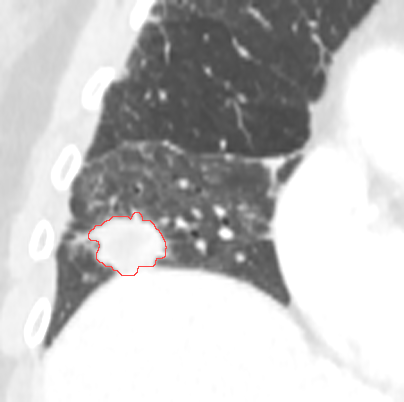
Thoracic CT, magnified coronal reformat, lung window settings.
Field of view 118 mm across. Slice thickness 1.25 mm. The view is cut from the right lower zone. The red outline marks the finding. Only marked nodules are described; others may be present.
This plane shows a solid nodule of about 22 x 18 mm in the lower zone of the right lung.